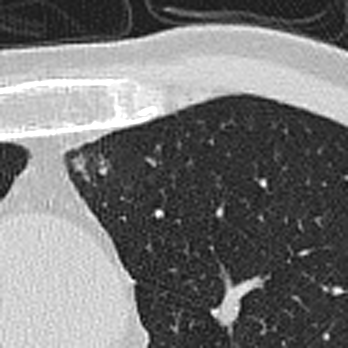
CT of the lungs, series of four magnified axial images, cranial to caudal, lung window settings.
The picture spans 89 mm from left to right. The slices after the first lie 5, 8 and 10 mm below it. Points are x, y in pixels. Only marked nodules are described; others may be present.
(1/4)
A solid nodule is seen in the lung; it measures about 0.5 x 0.4 cm on this slice. This slice passes near its upper edge. It lies at (79, 162).
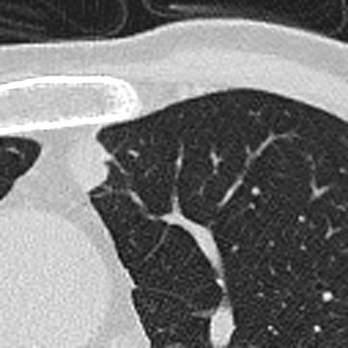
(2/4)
Solid nodule in the lung, about 1.4 x 1.0 cm. It is dense throughout, with no ground-glass part.
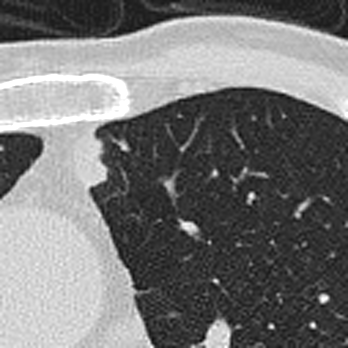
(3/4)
This slice shows a solid nodule of about 1.5 x 0.8 cm in the lung.
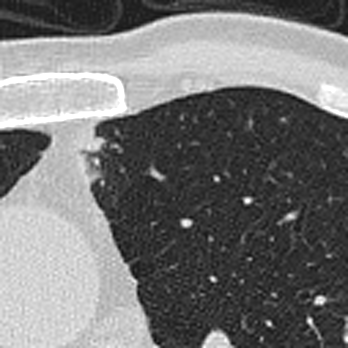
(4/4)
Solid nodule in the lung, about 0.6 x 0.6 cm. This slice passes near its lower edge. It lies at (93, 145).
Summary: Solid nodule in the lung, up to 1.5 cm on these images.